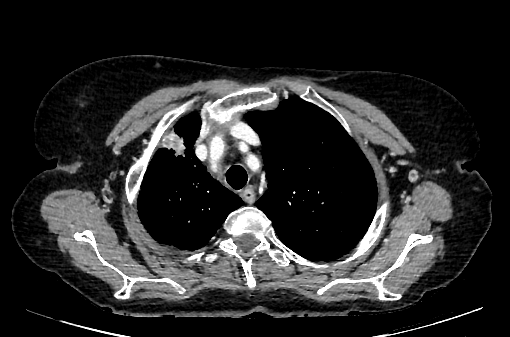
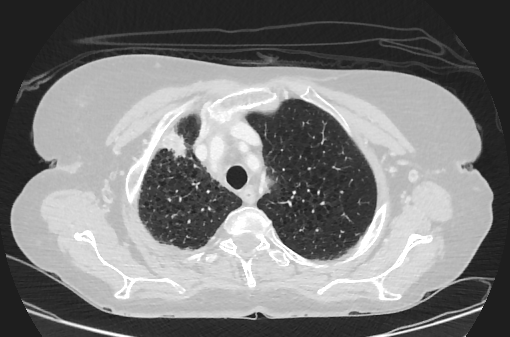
CT of the lungs, axial slice, mediastinal window, then lung window.
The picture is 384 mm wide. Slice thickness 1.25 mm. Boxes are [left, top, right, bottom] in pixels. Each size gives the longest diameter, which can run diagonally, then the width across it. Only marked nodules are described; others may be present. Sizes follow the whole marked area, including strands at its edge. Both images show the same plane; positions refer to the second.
A lesion is seen in the right upper lobe, anteriorly; it measures about 22 by 17 mm on this slice. Location on the image: [162, 129, 185, 156].